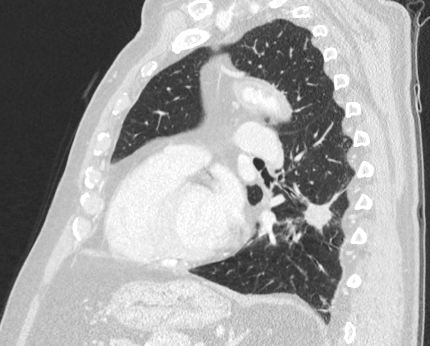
Chest CT, contrast-enhanced, sagittal reconstruction, lung window.
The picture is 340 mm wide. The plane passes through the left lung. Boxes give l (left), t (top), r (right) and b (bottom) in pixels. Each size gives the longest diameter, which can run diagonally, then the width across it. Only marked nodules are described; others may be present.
There is a round solid pulmonary nodule in the left lung, posterior, measuring about 23 by 22 mm. It is of uniform soft-tissue density and hides the vessels within it. Its bounding box is l=305, t=205, r=331, b=229.